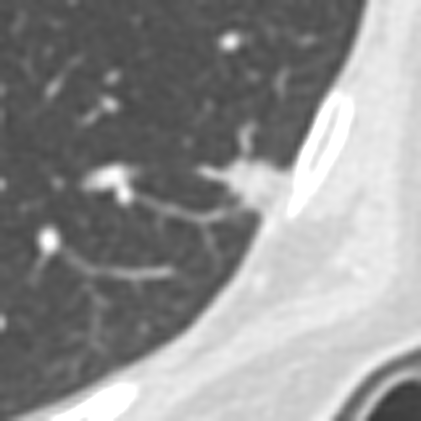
Chest CT, targeted axial slice, lung window settings.
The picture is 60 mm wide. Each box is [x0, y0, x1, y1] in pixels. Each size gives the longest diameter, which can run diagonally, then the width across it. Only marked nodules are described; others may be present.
- Findings: A solid nodule is seen in the lung, against the costal pleura; it measures about 10 x 9 mm on this slice.
- Appearance: It is of uniform soft-tissue density and hides the vessels within it.
- Position: [226, 158, 288, 220].